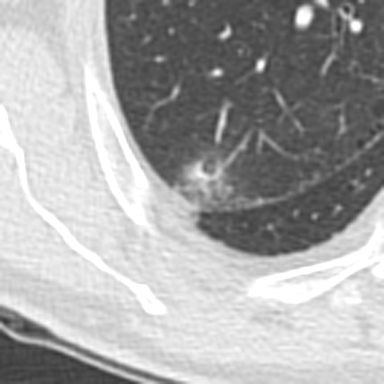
Chest CT, five magnified axial slices from top to bottom, lung window settings.
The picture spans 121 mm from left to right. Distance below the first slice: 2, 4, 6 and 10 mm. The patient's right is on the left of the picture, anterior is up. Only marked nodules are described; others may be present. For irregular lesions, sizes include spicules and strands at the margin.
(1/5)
There is a nodule in the lung, measuring about 21 x 17 mm.
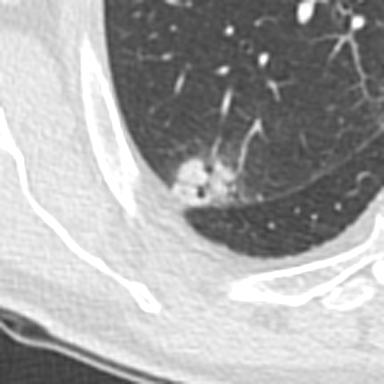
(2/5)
This slice shows a nodule of about 24 x 18 mm in the lung.
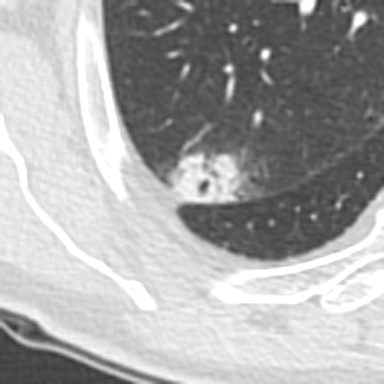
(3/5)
Nodule in the lung, about 30 x 19 mm.
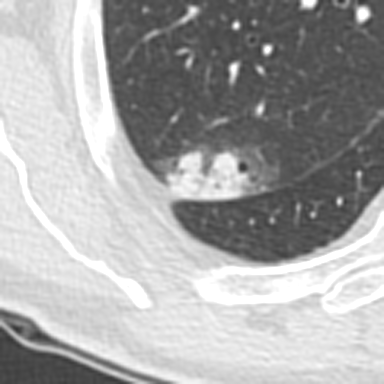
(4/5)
An oval nodule is seen in the lung; it measures about 29 x 19 mm on this slice.
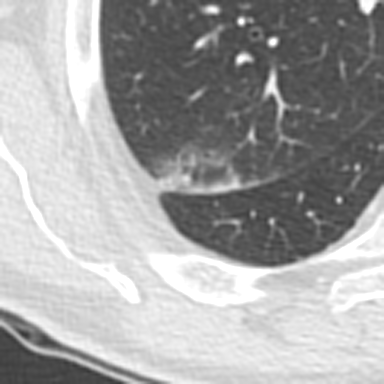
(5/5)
This slice shows a nodule of about 32 x 11 mm in the lung.
Conclusion: Nodule in the lung, up to 32 mm on these images.